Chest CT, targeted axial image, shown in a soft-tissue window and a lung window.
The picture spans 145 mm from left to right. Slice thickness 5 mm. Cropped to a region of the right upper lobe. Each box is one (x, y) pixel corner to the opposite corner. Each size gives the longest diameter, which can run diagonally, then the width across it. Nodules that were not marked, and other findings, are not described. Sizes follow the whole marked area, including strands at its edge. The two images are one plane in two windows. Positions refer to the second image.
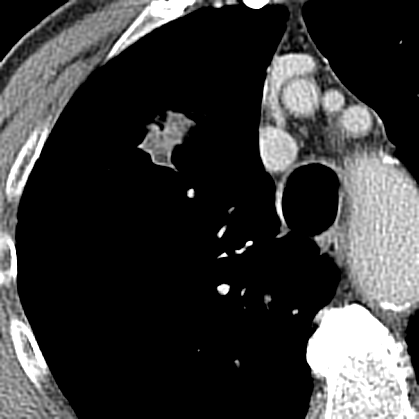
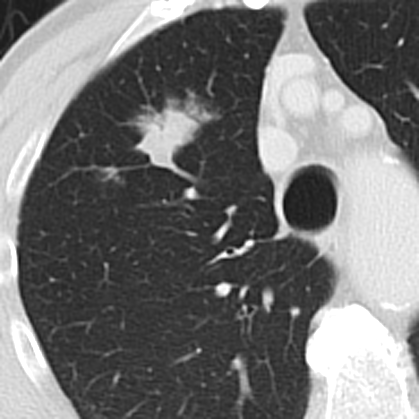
Irregular nodule or cluster of touching nodules in the right upper lobe, away from the chest wall, about 3.0 x 1.9 cm. It lies within (135, 107) to (214, 167).